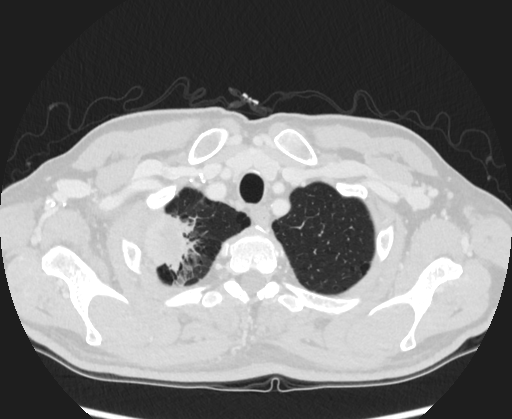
CT of the lungs with intravenous contrast, axial slice, lung window settings.
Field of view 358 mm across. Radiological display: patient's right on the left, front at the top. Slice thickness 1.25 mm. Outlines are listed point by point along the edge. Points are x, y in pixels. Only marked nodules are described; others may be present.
Findings: This slice shows a mass of about 41 x 34 mm in the apical zone of the right lung, in contact with the chest wall pleura. Its edge follows 160,215 148,232 147,245 151,252 151,260 156,265 165,262 172,269 178,270 182,253 190,247 185,246 181,234 190,231 191,228 168,216.